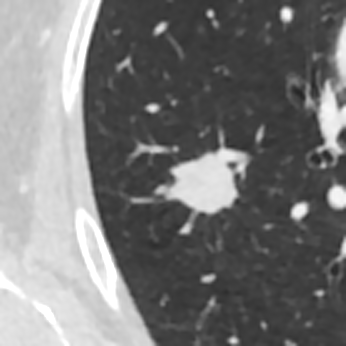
Chest CT, magnified axial slice, lung window (level -500, width 1500 HU).
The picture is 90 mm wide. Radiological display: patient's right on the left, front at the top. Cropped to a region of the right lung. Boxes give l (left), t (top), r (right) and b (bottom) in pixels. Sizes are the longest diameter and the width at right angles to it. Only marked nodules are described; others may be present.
Description: There is a solid lung nodule in the right lung, surrounded by aerated lung, measuring about 2.2 x 1.6 cm. It is dense throughout, with no ground-glass part. Position: l=156, t=155, r=237, b=215.
Conclusion: Solid lung nodule in the right lung, 2.2 cm.